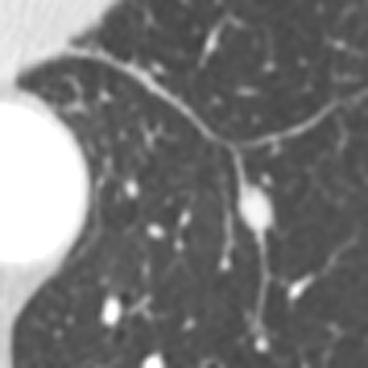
CT of the chest, series of three magnified axial images, cranial to caudal, lung window (level -600, width 1600 HU).
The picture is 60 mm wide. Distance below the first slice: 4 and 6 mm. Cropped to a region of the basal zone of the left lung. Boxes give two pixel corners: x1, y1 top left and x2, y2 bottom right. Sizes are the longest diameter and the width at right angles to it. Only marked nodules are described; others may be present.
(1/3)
There is a solid pulmonary nodule in the left basal zone, measuring about 8 x 5 mm. Its bounding box is x1=241 y1=186 x2=272 y2=231.
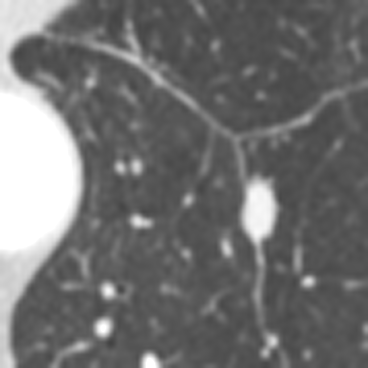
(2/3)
A solid pulmonary nodule is seen in the left basal zone, surrounded by aerated lung; it measures about 10 x 6 mm on this slice. It is of uniform soft-tissue density and hides the vessels within it. Its bounding box is x1=248 y1=182 x2=280 y2=241.
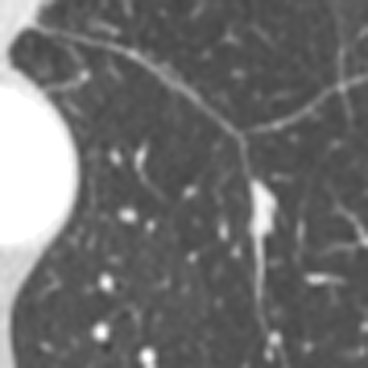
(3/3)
A solid pulmonary nodule is seen in the basal zone of the left lung; it measures about 8 x 4 mm on this slice. Location on the image: x1=256 y1=188 x2=276 y2=235.
Summary: Solid pulmonary nodule in the basal zone of the left lung, up to 10 mm on these images.